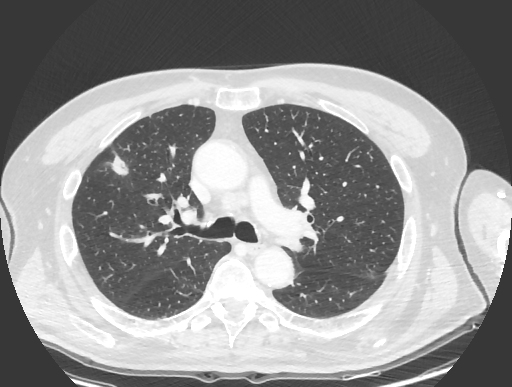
Chest CT, series of five axial images, cranial to caudal, lung window.
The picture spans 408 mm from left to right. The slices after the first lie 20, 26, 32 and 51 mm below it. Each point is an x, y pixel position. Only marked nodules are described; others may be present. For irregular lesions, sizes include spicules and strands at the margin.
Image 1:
A solid nodule is seen in the right lung, anteriorly; it measures about 19 x 12 mm on this slice. It is larger on the slices below. Location on the image: (118, 166).
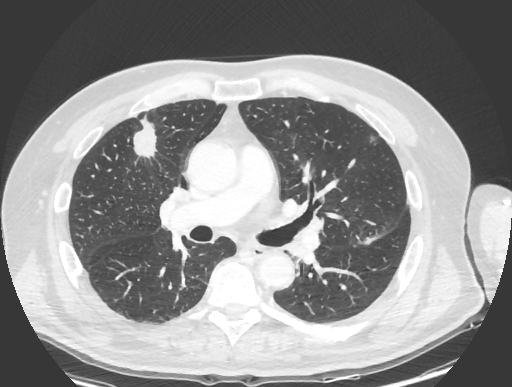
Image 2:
Solid mass in the right lung, anterior, about 36 x 19 mm. It lies at (144, 141).
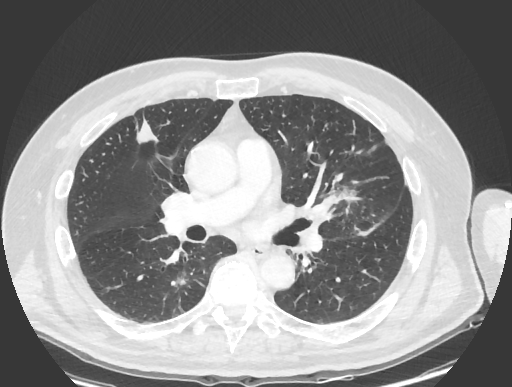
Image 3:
This slice shows at least two nodules. (1) Irregular nodule or cluster of touching nodules, 25 x 16 mm, in the right lung, anterior, at (146, 135). (2) 18 x 12 mm solid nodule in the left lung, at (345, 193).
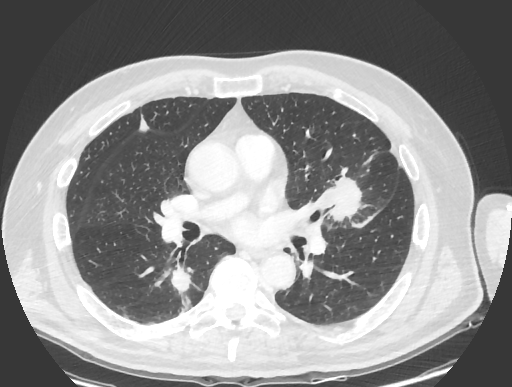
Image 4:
This slice shows two pulmonary lesions. (1) Solid nodule, 16 x 9 mm, in the right lung, anterior, at (144, 126). (2) Solid mass, 38 x 35 mm, in the left lung, at (344, 199).
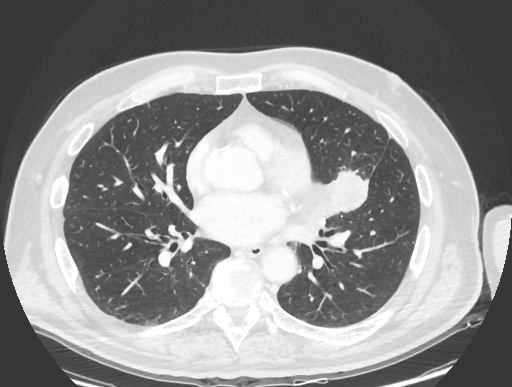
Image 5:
There is a solid mass in the left lung, measuring about 41 x 31 mm. Location on the image: (349, 191).
Impression: These slices show multiple lesions in both lungs.